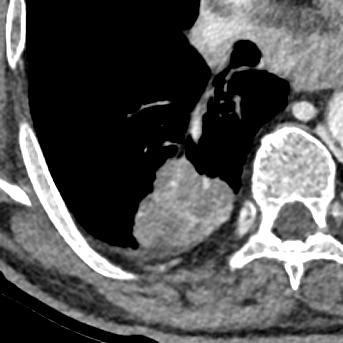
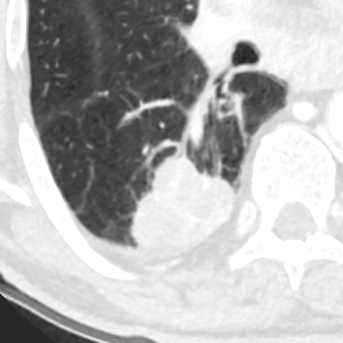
CT of the chest, targeted axial slice, shown in a soft-tissue window and a lung window.
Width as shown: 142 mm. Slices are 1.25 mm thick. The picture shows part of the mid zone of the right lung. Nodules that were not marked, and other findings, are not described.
- Findings: A solid lung mass is seen in the right mid zone; it measures about 46 by 36 mm on this slice.
- Appearance: It is of soft-tissue attenuation, about 70 HU.
- Impression: Mid zone of the right lung: solid lung mass, 46 mm.